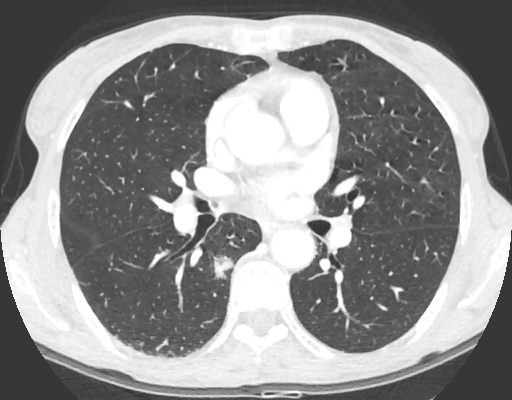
CT of the chest, series of six axial images, cranial to caudal, lung window settings.
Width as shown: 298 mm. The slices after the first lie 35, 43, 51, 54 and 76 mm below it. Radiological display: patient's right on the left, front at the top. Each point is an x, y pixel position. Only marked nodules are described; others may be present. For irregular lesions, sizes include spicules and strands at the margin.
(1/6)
A nodule is seen in the right mid lung; it measures about 1.3 x 1.0 cm on this slice. Position: (221, 265).
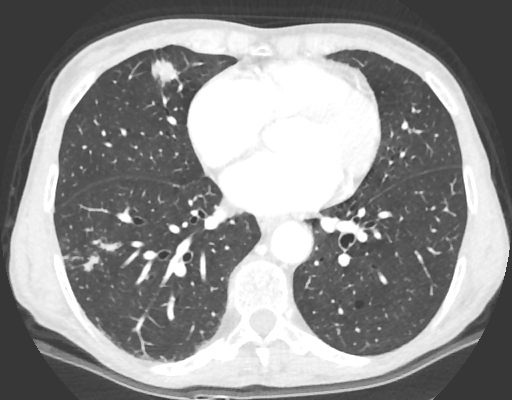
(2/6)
A solid nodule is seen in the right lung, anteriorly; it measures about 1.5 x 1.0 cm on this slice. Position: (166, 71).
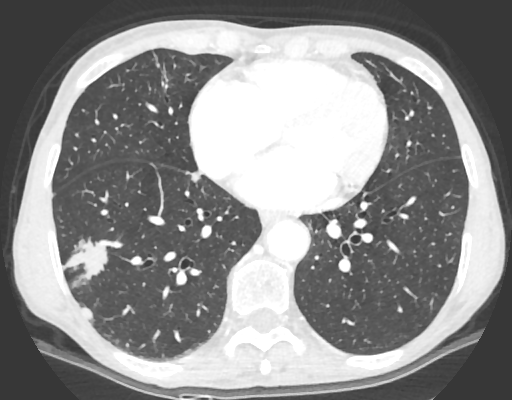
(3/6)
At least two nodules are seen on this slice. (1) Nodule, 0.8 x 0.6 cm, in the right lower zone, posterior, against the costal pleura, at (87, 313). (2) 2.7 x 1.9 cm cluster of touching nodules or irregular nodule in the right lower lobe, at (95, 257).
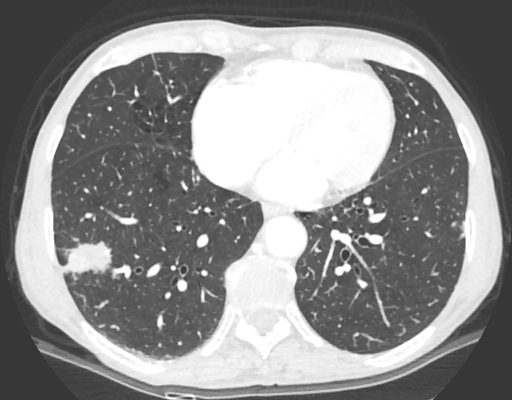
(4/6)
There is a solid nodule in the right lower lobe, measuring about 2.4 x 1.6 cm. It is dense throughout, with no ground-glass part. Position: (87, 257).
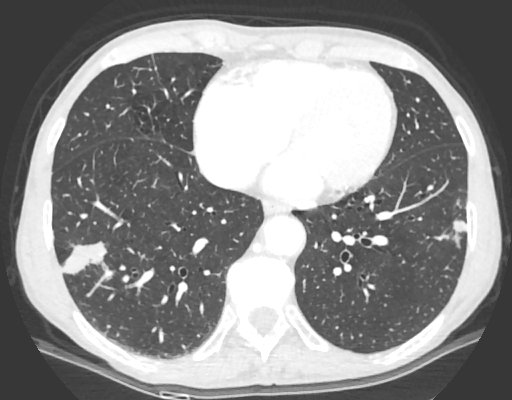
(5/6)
Two nodules are seen on this slice. (1) Solid nodule, 2.8 x 1.6 cm, in the right lower lobe, at (82, 255). (2) Solid nodule, 0.9 x 0.8 cm, in the left lower lung, at (459, 226).
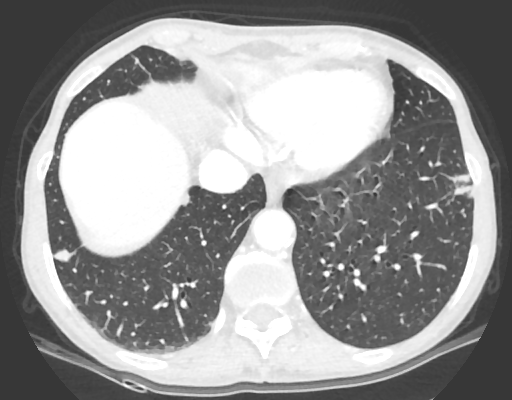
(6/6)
Solid nodule in the right lower lobe, abutting the pleura, about 0.9 x 0.8 cm. It lies at (63, 256).
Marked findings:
These slices show multiple nodules in both lungs.